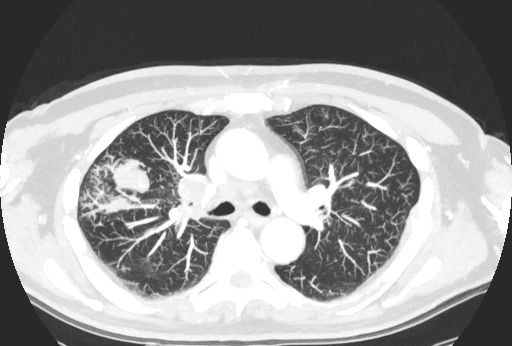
Chest CT, axial maximum intensity projection, 9 mm slab, lung window.
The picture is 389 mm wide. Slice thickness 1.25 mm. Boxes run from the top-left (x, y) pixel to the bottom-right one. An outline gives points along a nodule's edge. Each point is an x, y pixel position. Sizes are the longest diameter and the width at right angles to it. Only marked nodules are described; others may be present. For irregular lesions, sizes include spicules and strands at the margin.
- Findings: This projection shows two pulmonary lesions. (1) 3.3 x 1.3 cm solid nodule in the right lung, outline 135,206 127,203 125,199 120,197 111,201 109,204 103,205 93,199 93,203 96,203 99,206 98,209 105,208 108,212 119,208 127,209. (2) Solid mass, 3.2 x 2.6 cm, in the mid zone of the right lung, within (113, 160) to (148, 201).
- Impression: Multiple pulmonary lesions in the right lung, up to 3.3 cm here.